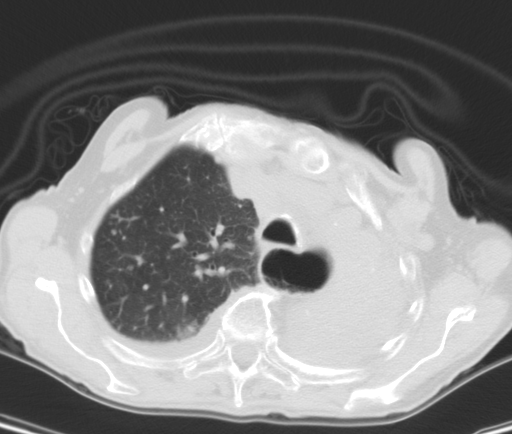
Thoracic CT without contrast, axial image, lung window (level -500, width 1500 HU).
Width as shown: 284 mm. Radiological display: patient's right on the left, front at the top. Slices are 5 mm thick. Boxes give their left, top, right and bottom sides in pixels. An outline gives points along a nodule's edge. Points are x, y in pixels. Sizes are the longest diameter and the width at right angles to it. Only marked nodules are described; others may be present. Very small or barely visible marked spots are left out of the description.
At least five nodules are seen on this slice. (1) 3 mm pulmonary nodule in the right lung, at (107, 282). (2) Pulmonary nodule, 4 mm, in the right lung, peripheral, at (114, 232). (3) Pulmonary nodule, 4 mm, in the right lung, surrounded by aerated lung, within left=127, top=264, right=133, bottom=271. (4) Pulmonary nodule, 13 x 8 mm, posterior, against the costal pleura, outline (197, 320) (195, 319) (183, 324) (184, 325) (178, 334) (184, 336) (193, 333) (197, 329). (5) 4 mm pulmonary nodule, at (249, 237).